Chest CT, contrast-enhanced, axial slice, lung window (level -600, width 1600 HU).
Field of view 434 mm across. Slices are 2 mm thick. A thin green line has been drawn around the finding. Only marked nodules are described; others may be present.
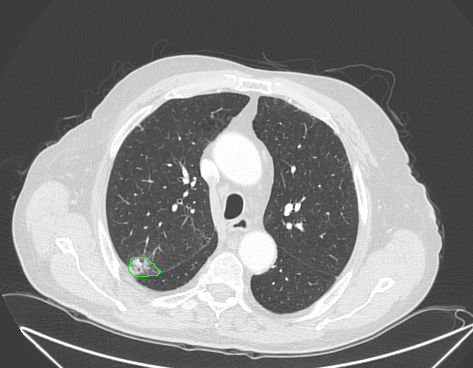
FINDINGS: This slice shows a nodule of about 2.8 x 1.7 cm in the right upper lung, posteriorly.
Impression: Upper zone of the right lung: nodule, 2.8 cm.